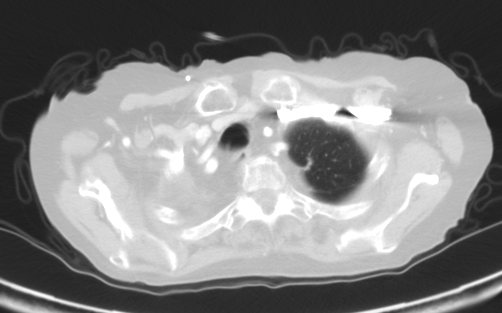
Chest CT, series of five axial images, cranial to caudal, lung window.
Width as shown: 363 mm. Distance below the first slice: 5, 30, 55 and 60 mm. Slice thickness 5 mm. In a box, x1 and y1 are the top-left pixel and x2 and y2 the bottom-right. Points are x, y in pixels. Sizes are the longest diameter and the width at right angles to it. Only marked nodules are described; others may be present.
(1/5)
Cluster of touching nodules or irregular nodule in the left upper lobe, away from the chest wall, about 1.0 x 0.6 cm. Position: x1=304 y1=158 x2=312 y2=170.
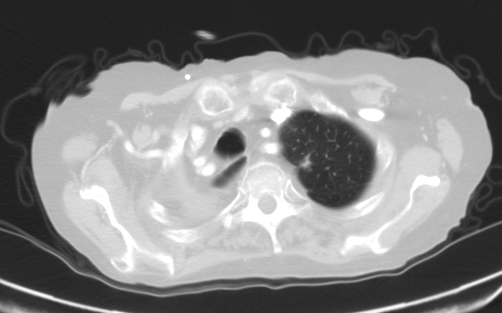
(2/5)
An irregular lung nodule is seen in the left upper lobe, surrounded by aerated lung; it measures about 1.0 x 0.6 cm on this slice. It lies within x1=301 y1=156 x2=311 y2=168.
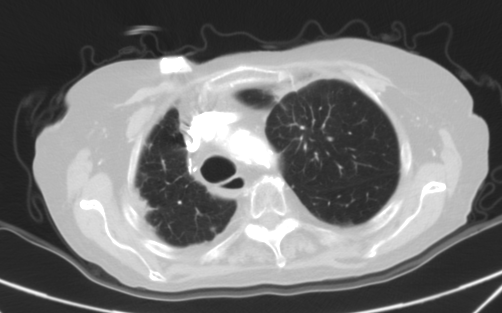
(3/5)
This slice shows a lung nodule of about 0.4 x 0.4 cm in the right lung, posterior, subpleural. Location on the image: (212, 229).
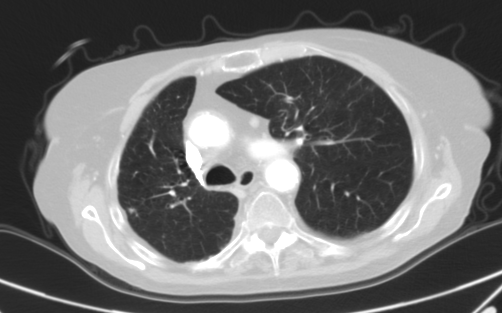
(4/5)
Lung nodule in the right lung, posteriorly, peripheral, about 0.5 x 0.4 cm. Distance to the pleura is about 2 mm. Position: x1=129 y1=208 x2=135 y2=213.
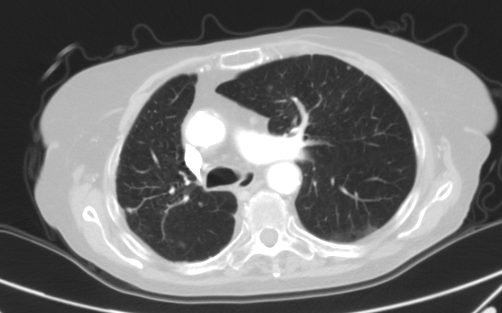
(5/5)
There are three pulmonary nodules on this slice. (1) 0.5 x 0.4 cm lung nodule in the right lung, posterior, peripheral, at (129, 210). (2) Lung nodule, 0.4 x 0.3 cm, in the right lung, posteriorly, surrounded by aerated lung, at (202, 205). (3) Lung nodule, 0.3 x 0.3 cm, in the upper zone of the left lung, anterior, at (349, 67).
IMPRESSION: Multiple pulmonary nodules in both lungs.